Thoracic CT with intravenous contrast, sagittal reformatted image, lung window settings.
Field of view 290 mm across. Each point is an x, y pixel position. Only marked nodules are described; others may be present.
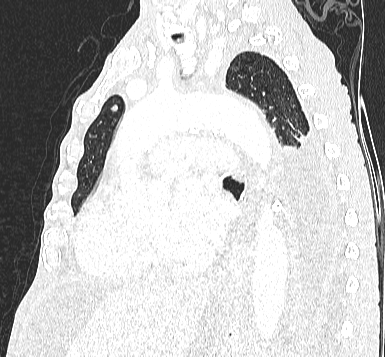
FINDINGS: There is a solid nodule in the lung, anterior, measuring about 0.5 x 0.4 cm. It is dense throughout, with no ground-glass part. Location on the image: (116, 107).